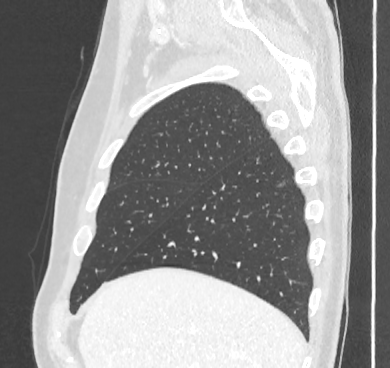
Thoracic CT, contrast-enhanced, sagittal reformatted image, lung window (level -600, width 1600 HU).
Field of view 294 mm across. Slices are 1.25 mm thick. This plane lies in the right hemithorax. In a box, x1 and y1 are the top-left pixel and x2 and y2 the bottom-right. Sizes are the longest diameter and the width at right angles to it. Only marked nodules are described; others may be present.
On this image: This plane shows a ground-glass nodule of about 6 x 4 mm in the right mid zone, posterior. It is hazy and does not hide the vessels running through it. Average density about -650 HU. Position: x1=278 y1=182 x2=285 y2=186.